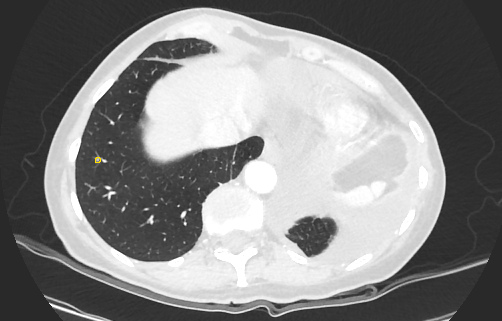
CT of the chest, contrast-enhanced, axial slice, lung window settings.
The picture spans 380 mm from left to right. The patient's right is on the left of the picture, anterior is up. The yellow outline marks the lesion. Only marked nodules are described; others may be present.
- Findings: Lung nodule in the lower zone of the right lung, about 0.3 x 0.3 cm.
- Impression: Right lower lung: lung nodule, 0.3 cm.